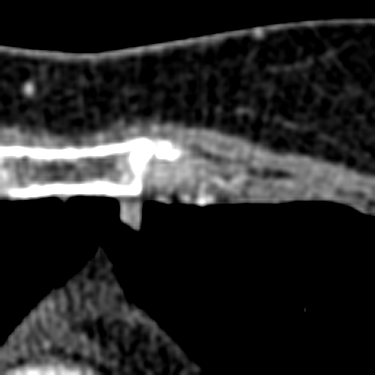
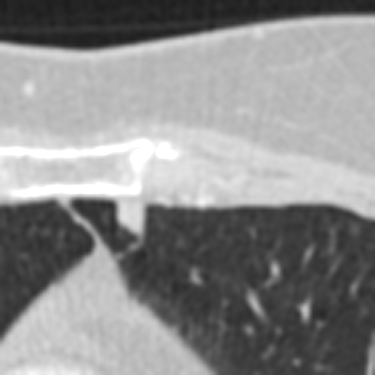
CT of the chest, transverse slice, magnified, mediastinal window, then lung window.
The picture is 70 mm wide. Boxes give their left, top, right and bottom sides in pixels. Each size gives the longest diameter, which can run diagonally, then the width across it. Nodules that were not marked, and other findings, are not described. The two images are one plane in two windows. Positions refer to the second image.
A solid lesion is seen in the lung; it measures about 0.8 x 0.6 cm on this slice. It is of uniform soft-tissue density and hides the vessels within it. Its bounding box is left=119, top=202, right=142, bottom=238.